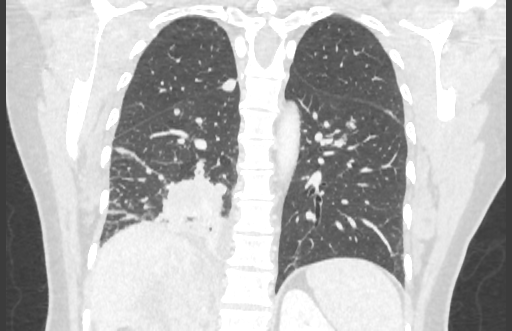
CT of the chest with intravenous contrast, coronal reconstruction, lung window (level -600, width 1600 HU).
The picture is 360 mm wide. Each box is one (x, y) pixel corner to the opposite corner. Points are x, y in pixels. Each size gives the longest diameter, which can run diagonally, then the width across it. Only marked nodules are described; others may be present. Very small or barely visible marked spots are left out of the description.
- Findings: This plane shows at least two nodules. (1) 4 mm nodule in the right lung, at (177, 111). (2) Solid nodule, 11 x 9 mm, in the right lung, within (224, 78) to (236, 92).
- Impression: Multiple pulmonary nodules in the right lung, up to 11 mm here.